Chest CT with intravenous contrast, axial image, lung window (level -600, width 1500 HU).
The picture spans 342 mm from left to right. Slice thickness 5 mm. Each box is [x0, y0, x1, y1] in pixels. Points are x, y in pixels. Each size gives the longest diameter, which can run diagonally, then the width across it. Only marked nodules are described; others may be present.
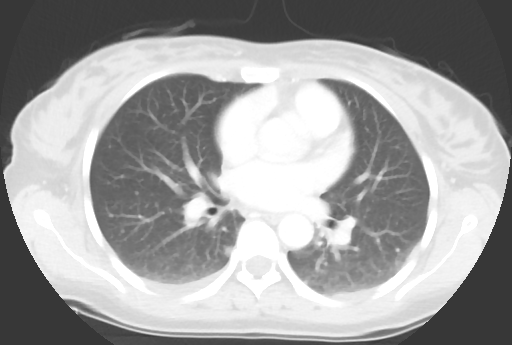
This slice shows three pulmonary nodules. (1) Nodule, 3 mm, in the right lung, surrounded by aerated lung, at (136, 192). (2) Nodule, 10 by 8 mm, in the right lung, posteriorly, within [224, 245, 235, 259]. (3) 4 mm nodule in the left lung, posterior, subpleural, at (398, 250).